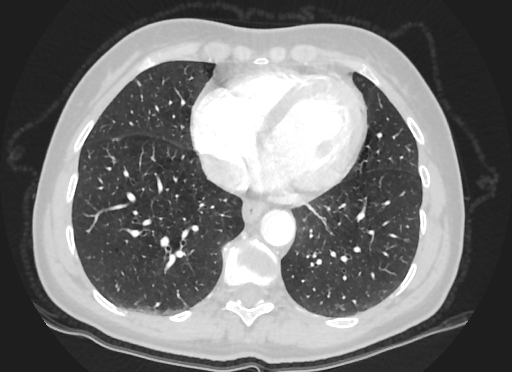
CT of the lungs, five axial slices from top to bottom, lung window settings.
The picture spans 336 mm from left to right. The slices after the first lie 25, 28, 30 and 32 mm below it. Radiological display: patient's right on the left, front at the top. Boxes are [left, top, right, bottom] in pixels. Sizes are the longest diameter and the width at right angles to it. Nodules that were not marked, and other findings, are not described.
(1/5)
No nodule is marked on this slice.
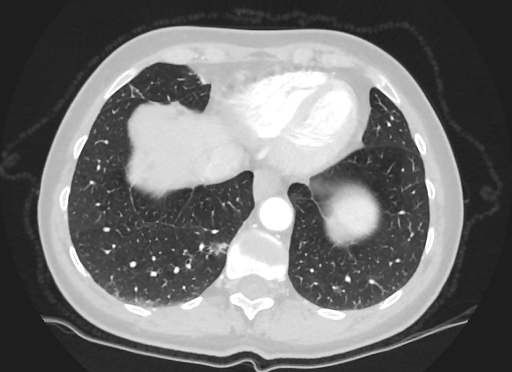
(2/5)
This slice shows a solid lung nodule of about 12 x 8 mm in the right lower lobe, posteriorly. It lies within [209, 242, 227, 254].
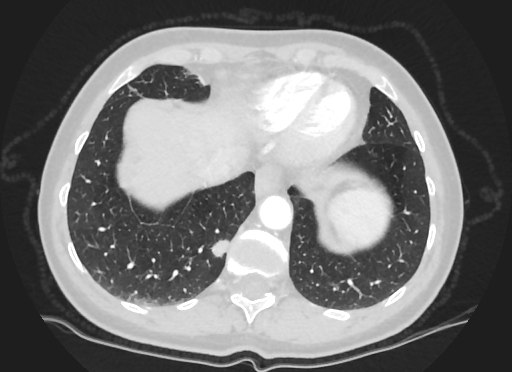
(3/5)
At this level it is about 13 x 11 mm. It lies within [211, 241, 229, 257].
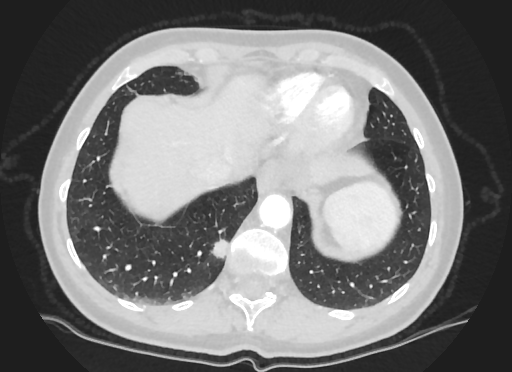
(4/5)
The lung nodule measures about 13 x 10 mm here. It is largest on this slice. It is of uniform soft-tissue density and hides the vessels within it. Position: [212, 239, 229, 258].
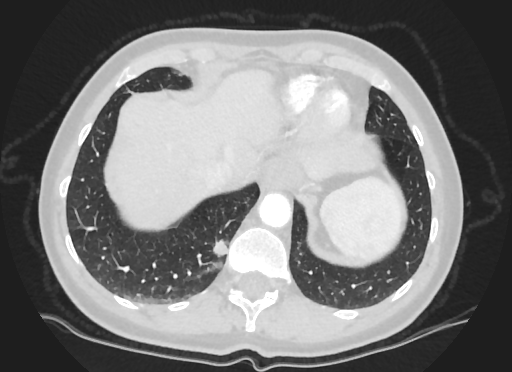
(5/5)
About 12 x 10 mm here. Position: [214, 239, 228, 257].
Summary: Solid lung nodule in the right lower lobe, up to 13 mm on these images.